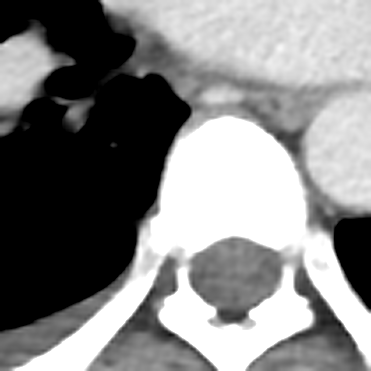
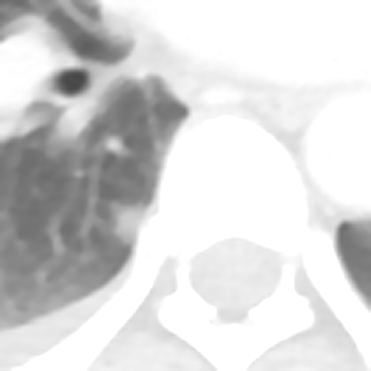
CT of the chest, magnified axial slice, mediastinal window, then lung window.
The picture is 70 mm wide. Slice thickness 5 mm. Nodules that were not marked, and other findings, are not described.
FINDINGS: There is an ovoid nodule in the lung, measuring about 10 x 8 mm.
IMPRESSION: Nodule in the lung, 10 mm.